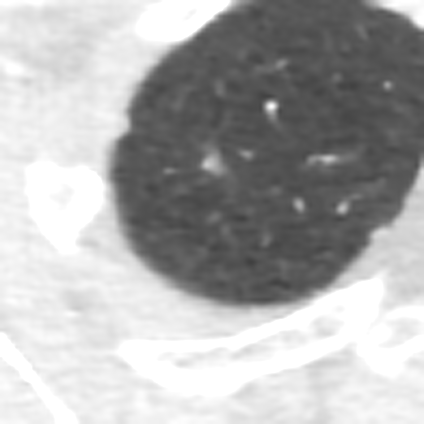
Chest CT, magnified axial image, lung window.
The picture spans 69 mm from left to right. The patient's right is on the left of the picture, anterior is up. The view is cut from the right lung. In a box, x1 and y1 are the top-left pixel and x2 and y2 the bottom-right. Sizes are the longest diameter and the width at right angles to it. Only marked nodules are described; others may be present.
- Findings: There is a pulmonary nodule in the right lung, measuring about 3 mm. It is larger on the slices above.
- Position: Its bounding box is x1=205 y1=156 x2=220 y2=172.